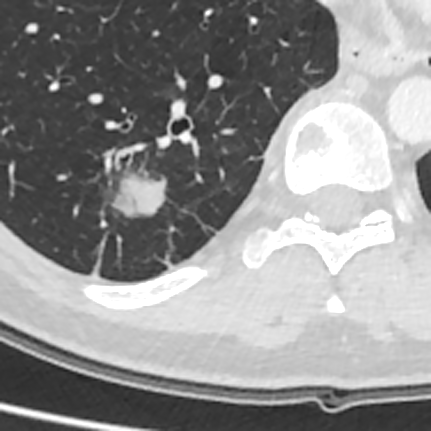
Chest CT, series of seven magnified axial images, cranial to caudal, lung window settings.
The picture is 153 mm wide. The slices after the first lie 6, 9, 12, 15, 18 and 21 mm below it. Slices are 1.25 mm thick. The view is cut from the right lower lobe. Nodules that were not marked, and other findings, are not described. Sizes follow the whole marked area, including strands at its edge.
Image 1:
A solid mass is seen in the right lower lobe; it measures about 24 x 16 mm on this slice.
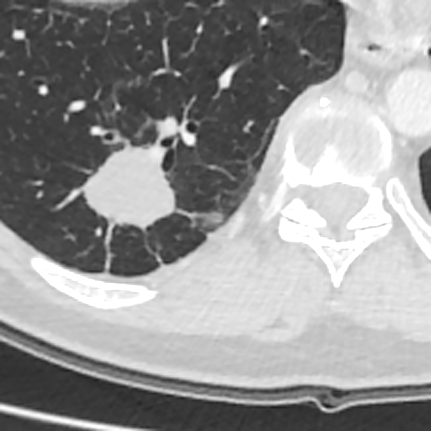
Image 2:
It measures about 35 x 29 mm on this slice.
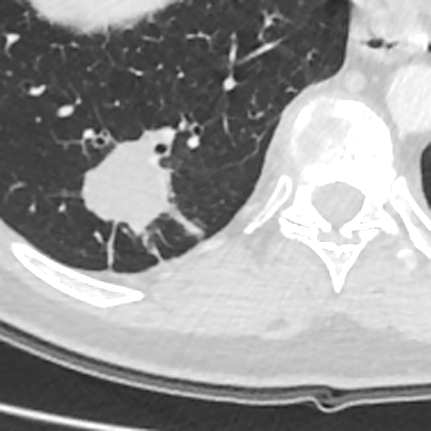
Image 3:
About 38 x 31 mm here. It is of uniform soft-tissue density and hides the vessels within it.
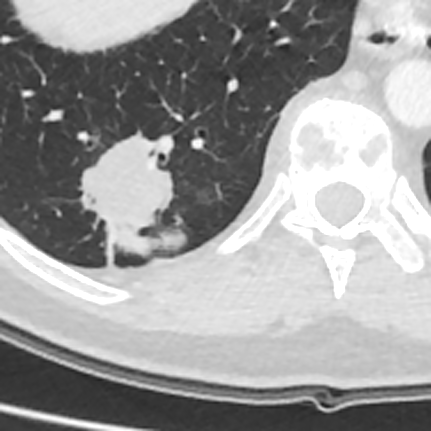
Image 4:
It measures about 47 x 42 mm on this slice.
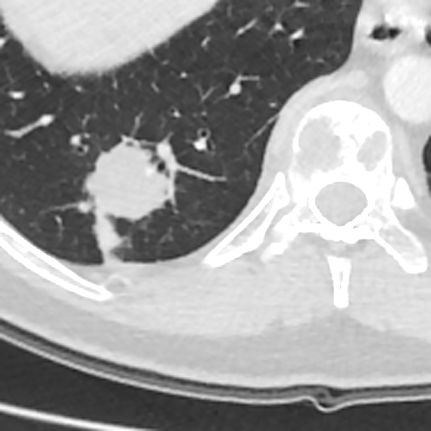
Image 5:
At this level it is about 45 x 32 mm.
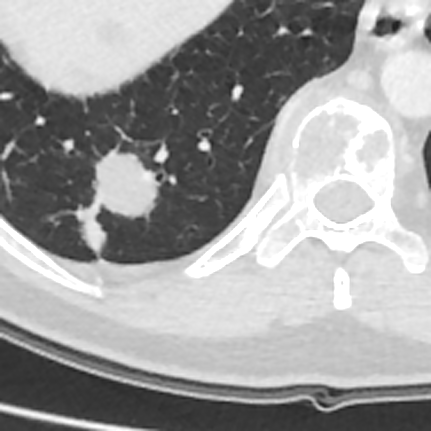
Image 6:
The mass measures about 39 x 28 mm here.
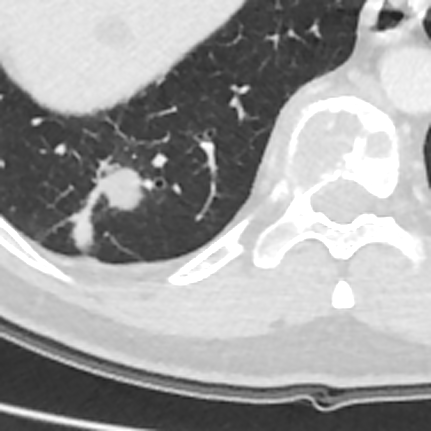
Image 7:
It measures about 36 x 16 mm on this slice.
Impression: Solid mass in the right lower lobe, up to 47 mm on these images.